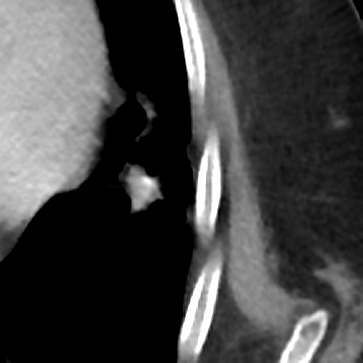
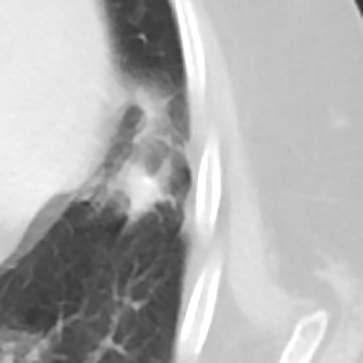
Chest CT, enlarged axial image, shown in a soft-tissue window and a lung window.
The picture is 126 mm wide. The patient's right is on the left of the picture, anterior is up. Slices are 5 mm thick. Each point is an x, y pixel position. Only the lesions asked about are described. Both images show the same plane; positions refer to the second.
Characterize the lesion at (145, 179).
Solid mass, about 50 x 28 mm.